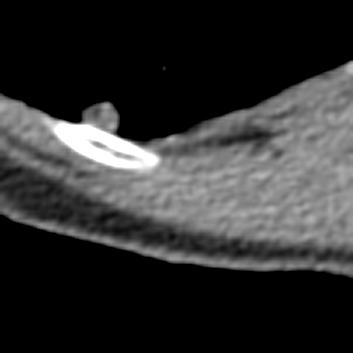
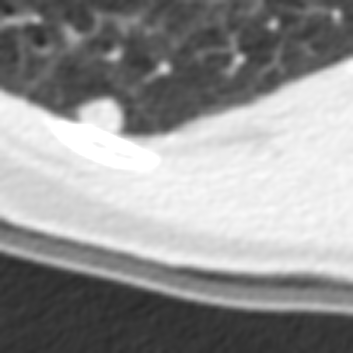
CT of the chest, axial image, magnified, shown in a soft-tissue window and a lung window.
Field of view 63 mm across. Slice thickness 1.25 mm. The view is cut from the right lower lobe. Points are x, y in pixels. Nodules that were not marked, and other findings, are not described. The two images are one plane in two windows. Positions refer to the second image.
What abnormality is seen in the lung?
Solid lung nodule in the right lower lobe, against the costal pleura, about 8 mm.
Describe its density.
It is of uniform soft-tissue density and hides the vessels within it.
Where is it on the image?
Position: (105, 117).